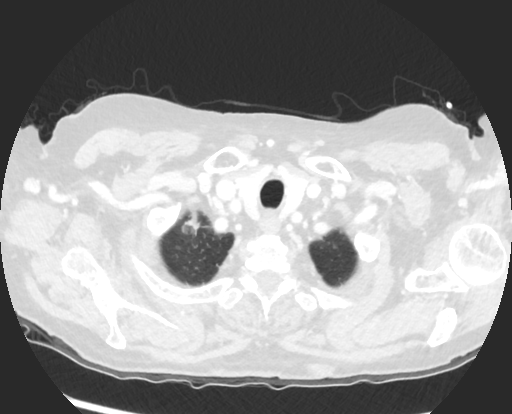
CT of the chest, five axial slices from top to bottom, lung window.
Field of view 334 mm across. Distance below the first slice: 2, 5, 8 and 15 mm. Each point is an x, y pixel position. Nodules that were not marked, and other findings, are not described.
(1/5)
Solid nodule in the right lung, about 10 by 10 mm. It is larger on the slices below. Location on the image: (193, 223).
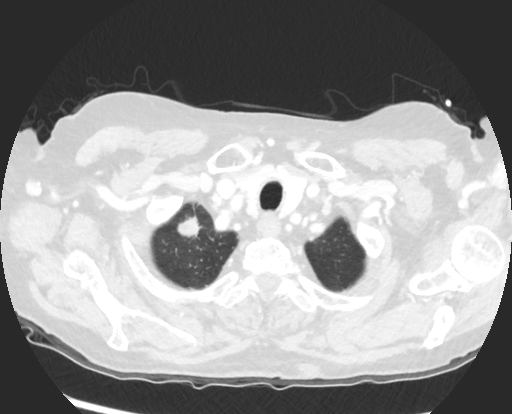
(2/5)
A solid nodule is seen in the right lung; it measures about 15 by 12 mm on this slice. Location on the image: (190, 228).
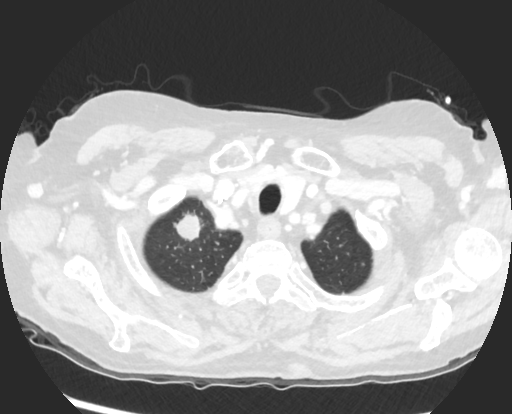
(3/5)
There is a solid nodule in the right lung, measuring about 18 by 16 mm. It is of uniform soft-tissue density and hides the vessels within it. It lies at (190, 227).
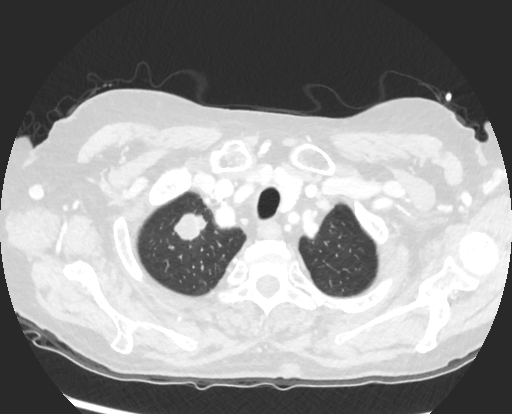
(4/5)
There is a solid nodule in the right lung, measuring about 20 by 17 mm. Position: (190, 227).
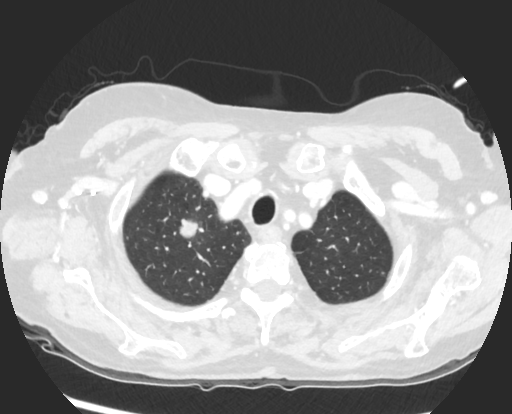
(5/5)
A solid nodule is seen in the right lung; it measures about 14 by 12 mm on this slice. It is larger on the slices above. Location on the image: (189, 229).
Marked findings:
Solid nodule in the right lung. It measures 20 by 17 mm on its widest slice and 19 mm from top to bottom, volume about 2.9 mL.